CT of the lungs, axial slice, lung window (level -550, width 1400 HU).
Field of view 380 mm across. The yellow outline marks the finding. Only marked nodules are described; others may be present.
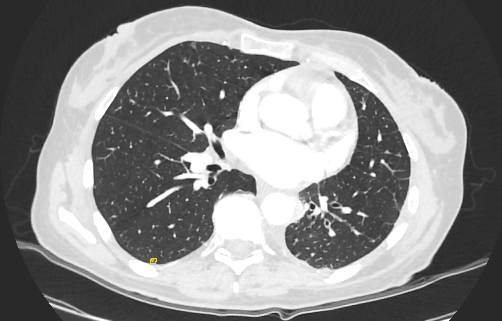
Description: This slice shows a nodule of about 4 mm in the right lung, posteriorly, in contact with the chest wall pleura.
Summary: Right lung: nodule, 4 mm in average diameter.